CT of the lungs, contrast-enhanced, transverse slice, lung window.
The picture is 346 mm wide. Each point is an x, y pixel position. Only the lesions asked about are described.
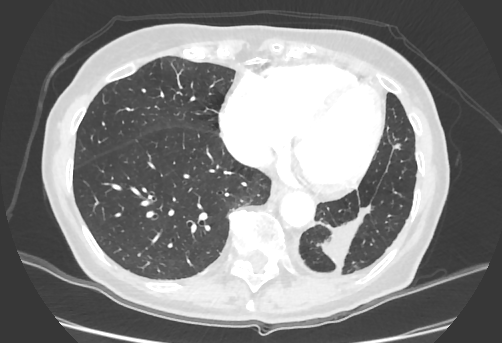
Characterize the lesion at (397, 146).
Solid lung nodule in the left basal lung, peripheral, about 6 mm.